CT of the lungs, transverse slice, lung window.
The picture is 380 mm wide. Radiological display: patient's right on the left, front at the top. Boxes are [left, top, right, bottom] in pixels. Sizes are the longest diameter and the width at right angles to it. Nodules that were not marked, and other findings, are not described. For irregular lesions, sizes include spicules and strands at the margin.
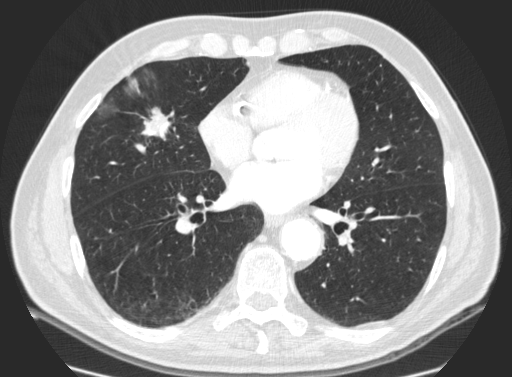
- Findings: A lobulated or irregular solid nodule is seen in the right lung, anteriorly, away from the chest wall; it measures about 21 by 20 mm on this slice.
- Position: [143, 110, 169, 136].
- Impression: Solid nodule in the right lung, 21 mm.